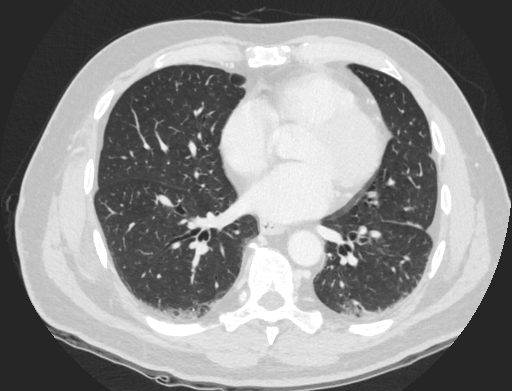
CT of the lungs, series of seven axial images, cranial to caudal, lung window (level -500, width 1500 HU).
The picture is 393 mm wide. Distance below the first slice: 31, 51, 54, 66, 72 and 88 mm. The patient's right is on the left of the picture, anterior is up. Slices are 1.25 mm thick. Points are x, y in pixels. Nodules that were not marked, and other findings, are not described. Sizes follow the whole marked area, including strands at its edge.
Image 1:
No marked nodule on this slice.
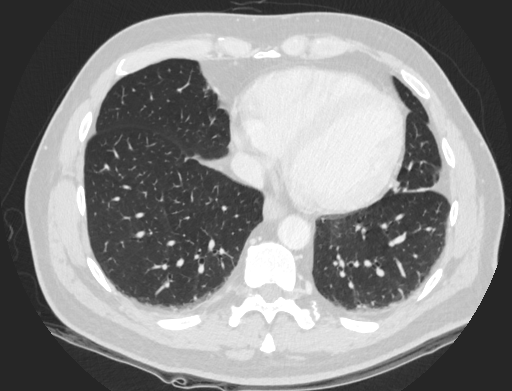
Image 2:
No nodule is recorded at this level.
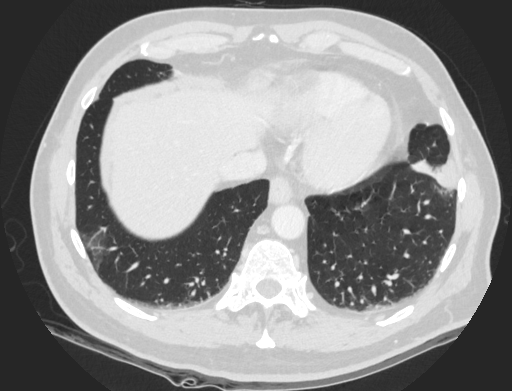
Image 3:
This slice shows a solid mass of about 23 x 12 mm in the left lower zone, anterior. It is larger on the slices below. It lies at (450, 172).
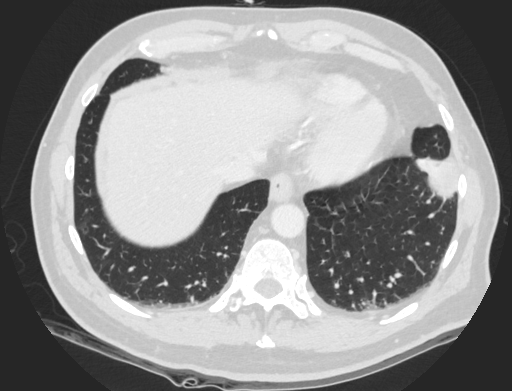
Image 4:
This slice shows a solid mass of about 31 x 22 mm in the lower zone of the left lung, anteriorly. It lies at (444, 181).
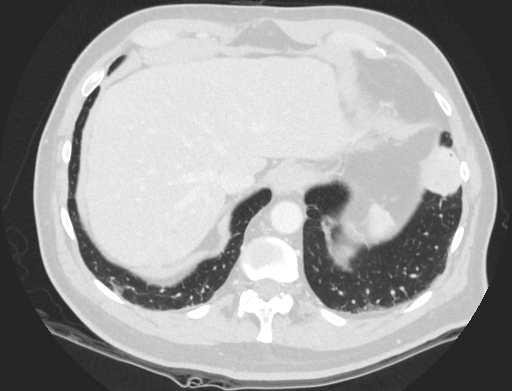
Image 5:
Solid mass in the left lower lung, anteriorly, about 36 x 30 mm. Position: (442, 173).
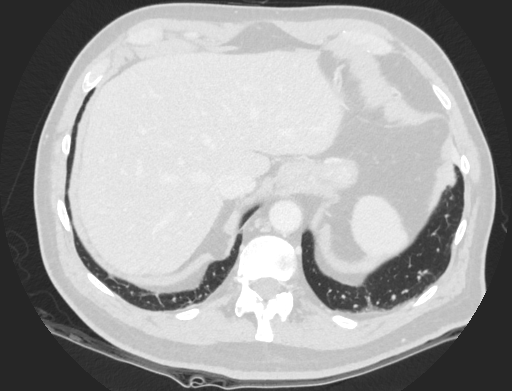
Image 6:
There is a solid mass in the left lower lung, anterior, measuring about 19 x 8 mm. This slice passes near its lower edge. Location on the image: (450, 179).
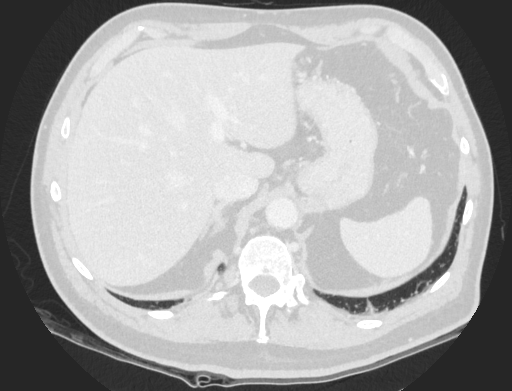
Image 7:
No nodule is marked on this slice.
IMPRESSION: Solid mass in the left lower zone. It is 36 x 30 mm at its widest and spans 25 mm craniocaudally.